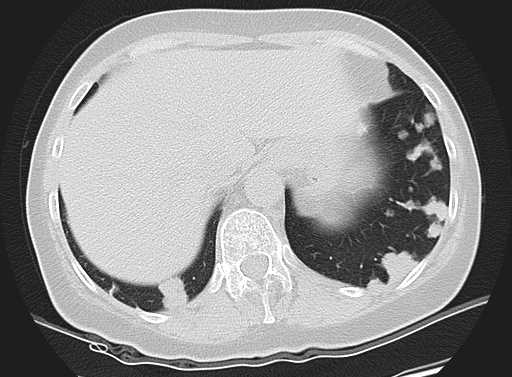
CT of the lungs, axial image, lung window settings.
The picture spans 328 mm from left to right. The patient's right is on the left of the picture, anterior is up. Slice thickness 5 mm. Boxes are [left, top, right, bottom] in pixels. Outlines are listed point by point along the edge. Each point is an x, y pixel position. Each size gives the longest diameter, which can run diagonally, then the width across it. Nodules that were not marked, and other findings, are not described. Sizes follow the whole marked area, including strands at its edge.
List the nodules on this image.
At least nine lesions are seen on this slice. (1) 2.3 x 2.1 cm solid nodule in the right lower lobe, posterior, outline 176,276 169,277 158,285 158,289 164,294 162,303 167,309 174,308 186,303 187,304 188,296 186,295 183,282. (2) Nodule, 0.6 x 0.5 cm, in the left lower lung, within [387, 209, 396, 216]. (3) 3.7 x 2.1 cm group of merging nodules or irregular mass in the left lower lobe, posteriorly, outline 417,260 406,251 397,256 388,254 382,261 388,271 387,281 383,283 374,280 368,285 368,289 379,293 390,291 400,283. (4) Nodule, 0.9 x 0.6 cm, in the left lower zone, away from the chest wall, within [397, 130, 409, 140]. (5) Nodule, 0.4 x 0.4 cm, in the lower zone of the left lung, away from the chest wall, at (411, 189). (6) Irregular nodule or cluster of touching nodules, 1.8 x 1.4 cm, in the left lower zone, outline 423,136 419,143 413,148 413,150 407,153 407,157 409,160 417,160 423,152 432,152 431,146. (7) 1.8 x 1.0 cm solid nodule in the left lower zone, anterior, within [415, 109, 435, 132]. (8) 3.1 x 2.5 cm irregular mass or group of merging nodules in the left lower lobe, posteriorly, within [405, 195, 445, 239]. (9) Solid nodule, 1.0 x 0.8 cm, in the lower zone of the left lung, within [429, 155, 442, 169].